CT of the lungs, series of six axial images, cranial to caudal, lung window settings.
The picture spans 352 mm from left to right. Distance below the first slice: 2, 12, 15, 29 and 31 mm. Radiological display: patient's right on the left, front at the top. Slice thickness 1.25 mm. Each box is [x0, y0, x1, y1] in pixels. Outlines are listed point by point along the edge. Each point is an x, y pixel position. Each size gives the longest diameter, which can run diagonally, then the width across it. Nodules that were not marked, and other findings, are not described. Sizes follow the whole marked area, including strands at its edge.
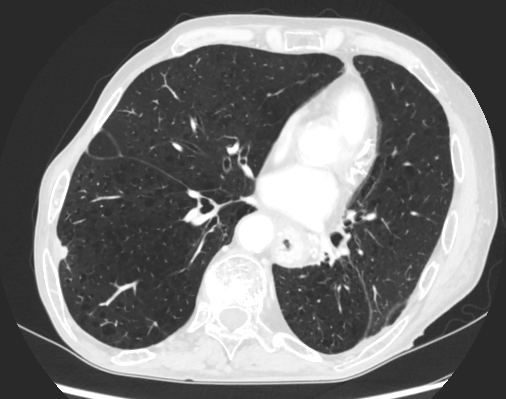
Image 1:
There is a solid nodule in the right lung, against the costal pleura, measuring about 11 by 7 mm. Its bounding box is [59, 246, 67, 260].
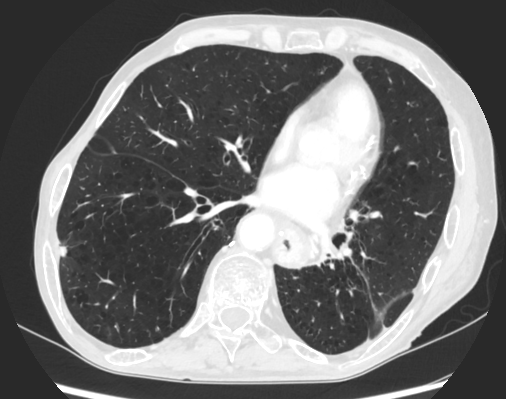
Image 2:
This slice shows a solid nodule of about 7 mm in the right lung. Position: [59, 247, 67, 257].
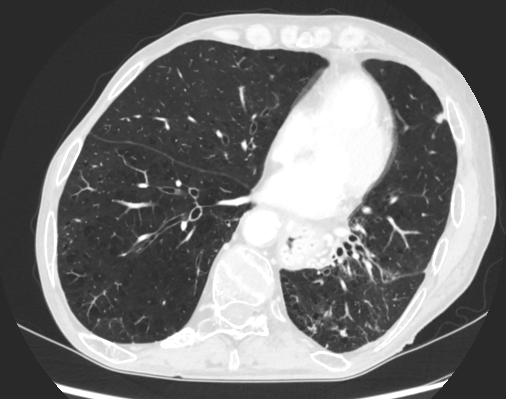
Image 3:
This slice shows at least three nodules. (1) 7 by 5 mm cluster of touching nodules or irregular nodule in the left lung, posterior, within [308, 325, 317, 333]. (2) 6 mm solid nodule in the left lung, posterior, within [340, 328, 347, 336]. (3) 10 by 8 mm nodule in the left lung, anteriorly, against the costal pleura, within [435, 111, 446, 124].
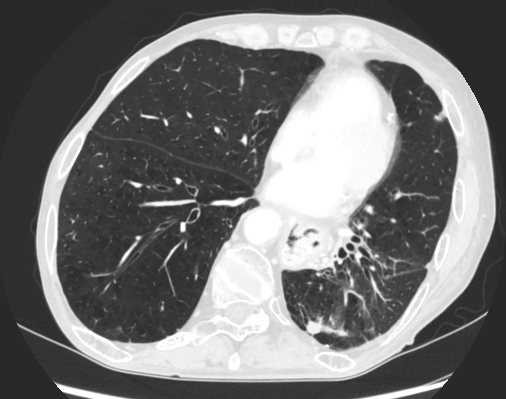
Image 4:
This slice shows at least two lesions. (1) Irregular mass or group of merging nodules, 34 by 14 mm, in the left lung, posteriorly, outline 304,324 309,333 322,331 333,332 338,336 350,336 347,330 343,331 344,323 338,329 322,326 323,316 317,316 318,323 310,320 306,326. (2) 10 by 8 mm irregular nodule or cluster of touching nodules in the left lung, anteriorly, against the costal pleura, within [435, 109, 446, 121].
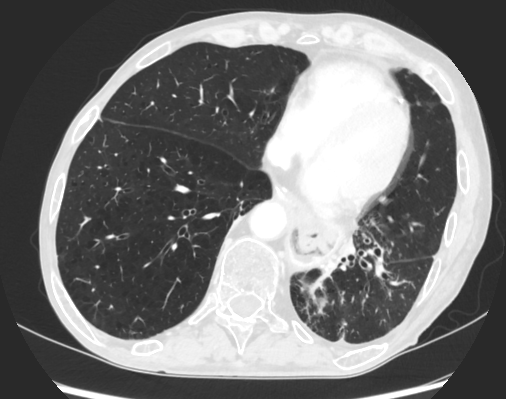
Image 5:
This slice shows an irregular mass or group of merging nodules of about 33 by 24 mm in the left lung, posterior. Location on the image: [298, 269, 332, 315].
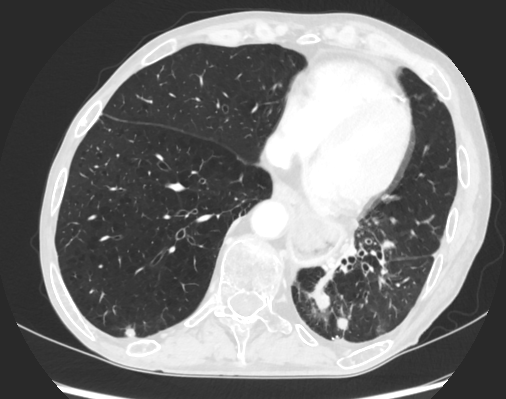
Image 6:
This slice shows at least two nodules. (1) Irregular nodule or cluster of touching nodules, 24 by 16 mm, in the left lung, posterior, within [309, 275, 330, 309]. (2) 10 by 8 mm solid nodule in the left lung, posterior, within [338, 319, 348, 330].
Impression: These slices show multiple lesions in both lungs.